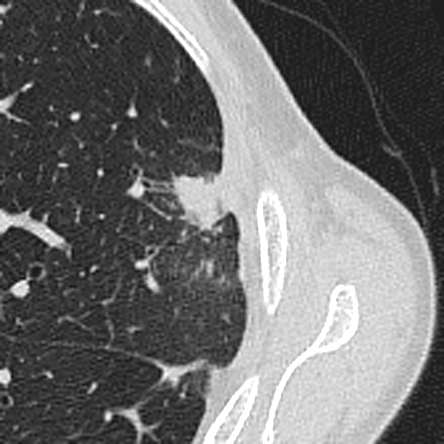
Thoracic CT, seven enlarged axial slices from top to bottom, lung window settings.
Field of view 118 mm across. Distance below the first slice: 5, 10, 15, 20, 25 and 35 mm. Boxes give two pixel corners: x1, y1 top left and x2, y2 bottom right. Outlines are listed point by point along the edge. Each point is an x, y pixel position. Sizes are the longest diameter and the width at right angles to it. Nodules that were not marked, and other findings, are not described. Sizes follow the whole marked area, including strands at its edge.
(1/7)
There is a solid nodule in the lung, measuring about 18 by 16 mm. It is larger on the slices below. Its edge follows 218,173 209,177 176,177 172,183 180,205 180,220 201,232 217,229 226,218.
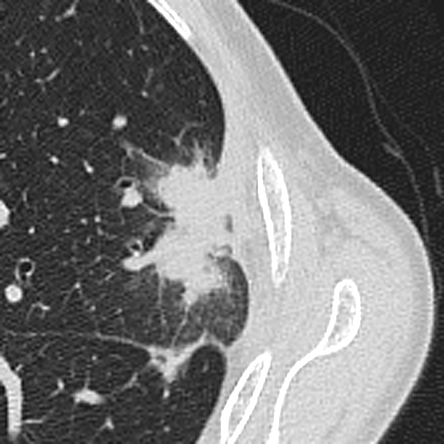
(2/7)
A group of merging nodules or irregular mass is seen in the lung; it measures about 44 by 28 mm on this slice. Its edge follows 204,148 192,163 175,164 156,186 169,217 124,266 149,269 160,282 178,285 177,302 186,311 226,286 221,257 232,240 224,187.
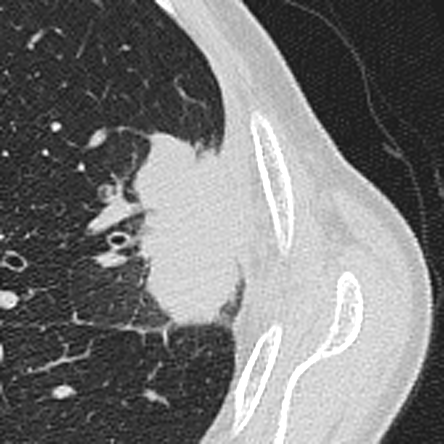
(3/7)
This slice shows a solid mass of about 54 by 34 mm in the lung, abutting the pleura. Outline: 225,133 217,148 200,150 149,135 151,155 132,184 143,211 135,244 151,269 148,291 183,329 213,326 242,291 247,199.
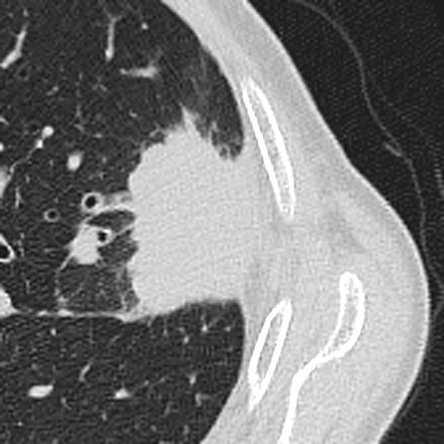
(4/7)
Solid mass in the lung, against the costal pleura, about 59 by 38 mm. Its outline runs through 185,108 143,154 122,207 137,246 124,263 136,324 236,300 253,264 253,160 244,146 222,158.
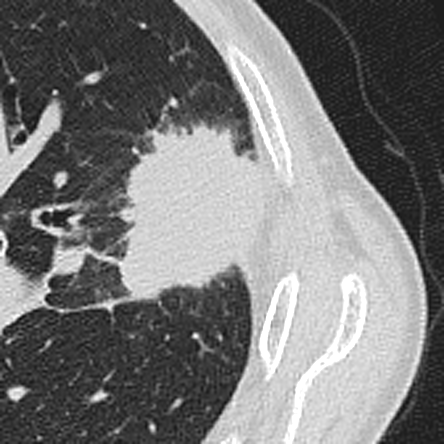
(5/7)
This slice shows a solid mass of about 52 by 38 mm in the lung, in contact with the chest wall pleura. Its outline runs through 231,130 209,124 157,130 150,152 139,160 122,215 127,254 119,268 134,299 209,287 242,265 261,222 266,181 255,151 238,150.
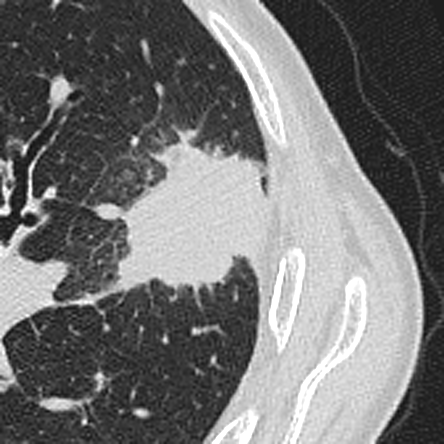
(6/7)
Two lesions are seen on this slice. (1) Nodule, 6 by 4 mm, surrounded by aerated lung, within x1=95 y1=373 x2=107 y2=395. (2) 50 by 38 mm solid mass, against the costal pleura, outline 260,167 243,153 221,156 192,145 160,153 164,177 120,222 127,254 119,263 117,290 131,292 155,279 204,287 238,261 252,263 271,223.
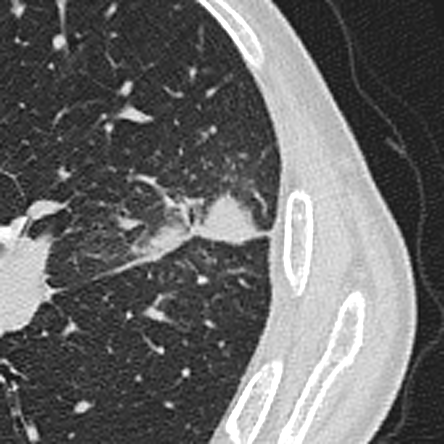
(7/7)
This slice shows a group of merging nodules or irregular mass of about 35 by 14 mm in the lung. This slice passes near its lower edge. Outline: 263,231 255,217 234,196 222,196 200,224 171,219 132,251 135,255 168,255 200,239 215,240 224,245 246,245 258,239.
Conclusion: Multiple pulmonary lesions.